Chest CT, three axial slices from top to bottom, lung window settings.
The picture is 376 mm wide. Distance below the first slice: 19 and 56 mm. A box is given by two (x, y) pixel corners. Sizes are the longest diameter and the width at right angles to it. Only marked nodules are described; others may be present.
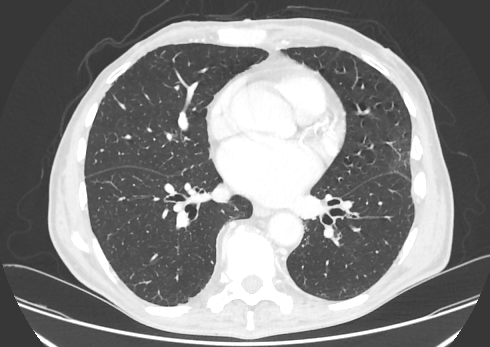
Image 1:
No nodule is recorded at this level.
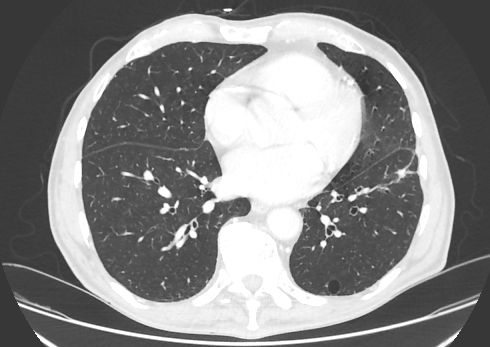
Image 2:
A solid nodule is seen in the lower zone of the left lung; it measures about 8 mm on this slice. It lies within (397, 169)-(405, 178).
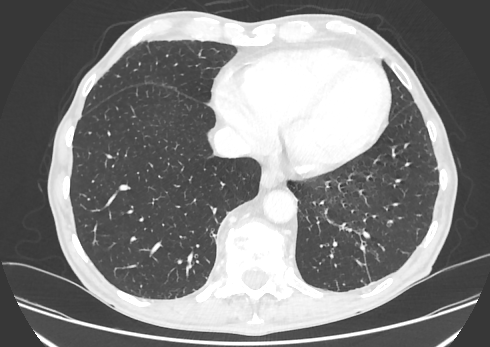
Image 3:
No marked nodule on this slice.
IMPRESSION: Solid nodule in the lower zone of the left lung, up to 8 mm on these images.